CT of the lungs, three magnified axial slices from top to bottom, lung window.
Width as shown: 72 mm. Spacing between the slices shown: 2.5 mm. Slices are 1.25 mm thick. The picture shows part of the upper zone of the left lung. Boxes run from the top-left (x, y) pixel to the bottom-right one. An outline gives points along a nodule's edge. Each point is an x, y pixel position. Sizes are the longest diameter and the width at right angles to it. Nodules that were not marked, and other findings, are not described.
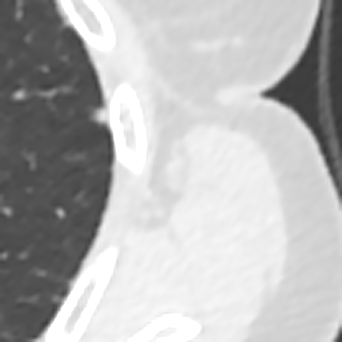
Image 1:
There is a nodule in the left upper lung, measuring about 3 mm. This slice passes near its upper edge. Position: (95, 109) to (107, 124).
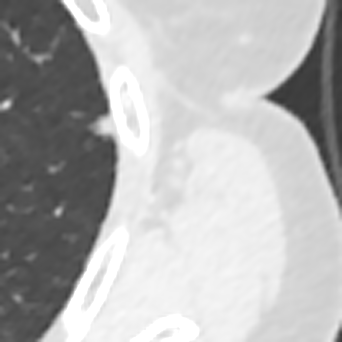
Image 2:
There is a nodule in the upper zone of the left lung, in contact with the chest wall pleura, measuring about 6 mm. Outline: 101,115 93,122 92,132 110,140 114,136 111,121.
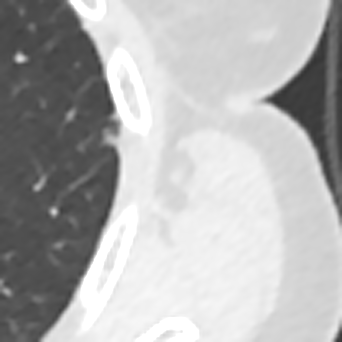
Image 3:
There is a nodule in the left upper zone, measuring about 4 mm. It is larger on the slices above. Its bounding box is (102, 132) to (117, 147).
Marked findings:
Nodule in the left upper lung. It has a volume of about 93 mm³ and a craniocaudal extent of 6 mm.